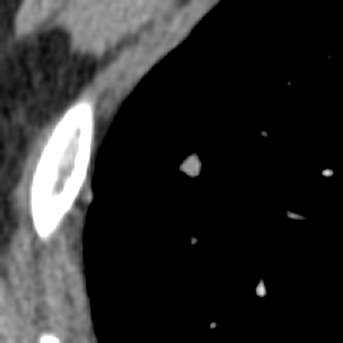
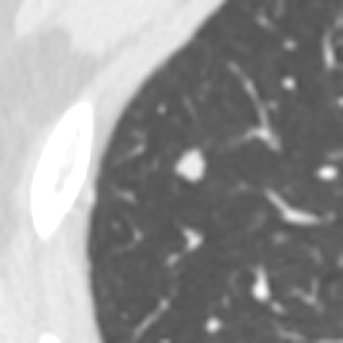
Chest CT, several views of one nodule.
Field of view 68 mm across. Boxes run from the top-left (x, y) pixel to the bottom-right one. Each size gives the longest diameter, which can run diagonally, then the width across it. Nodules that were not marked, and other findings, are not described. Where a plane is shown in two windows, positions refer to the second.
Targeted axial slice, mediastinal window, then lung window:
A nodule is seen in the lung, away from the chest wall; it measures about 0.4 x 0.3 cm on this slice. Location on the image: (185, 156) to (199, 176).
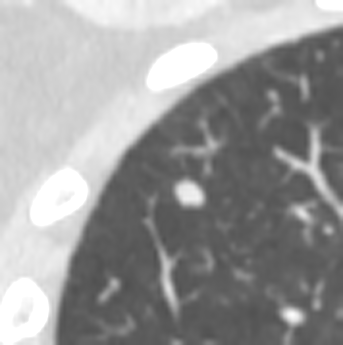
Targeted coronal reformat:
This plane shows a nodule of about 0.6 x 0.3 cm in the lung. Location on the image: (182, 183) to (202, 207).
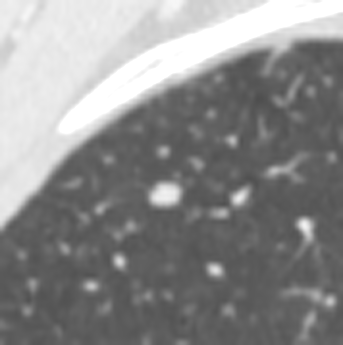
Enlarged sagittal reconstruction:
Nodule in the lung, about 0.5 x 0.4 cm. Its bounding box is (158, 183) to (176, 207).
Impression: Nodule in the lung. It measures 0.4 x 0.3 cm on its widest slice and 5 mm from top to bottom, volume about 43 mm³.